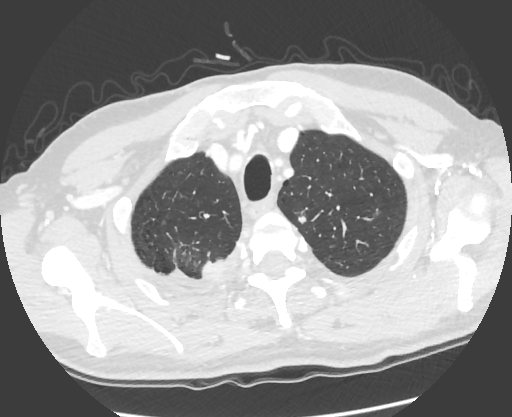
Chest CT, contrast-enhanced, axial slice, lung window (level -600, width 1600 HU).
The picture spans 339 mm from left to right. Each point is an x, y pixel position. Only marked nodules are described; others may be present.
Findings: Nodule in the left upper zone, about 6 mm. Position: (301, 219).
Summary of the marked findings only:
Nodule in the left upper zone, 6 mm in average diameter.